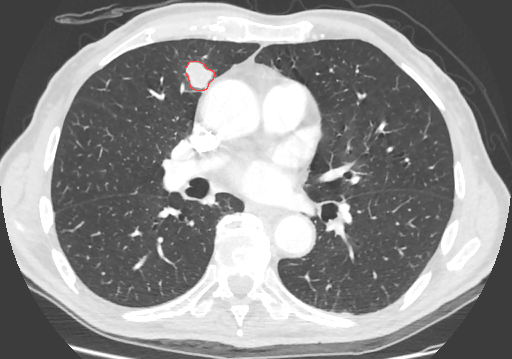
CT of the chest, transverse slice at the level of the middle lung zones, lung window settings.
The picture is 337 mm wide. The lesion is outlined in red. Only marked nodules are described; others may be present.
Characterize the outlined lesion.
Solid nodule in the mid zone of the right lung, anteriorly, against the mediastinum or hilum, about 20 by 17 mm.
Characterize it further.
It is dense throughout, with no ground-glass part.